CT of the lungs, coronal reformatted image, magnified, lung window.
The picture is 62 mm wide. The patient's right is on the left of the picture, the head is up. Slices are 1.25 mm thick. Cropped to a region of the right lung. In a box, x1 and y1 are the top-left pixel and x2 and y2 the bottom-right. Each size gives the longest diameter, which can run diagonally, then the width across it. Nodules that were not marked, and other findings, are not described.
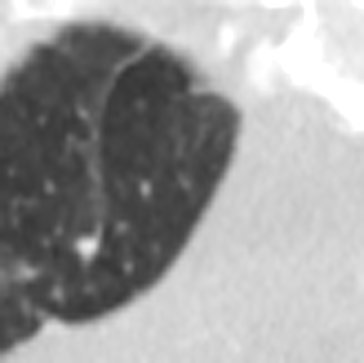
There is a nodule in the right lung, measuring about 5 mm. Position: x1=79 y1=234 x2=102 y2=262.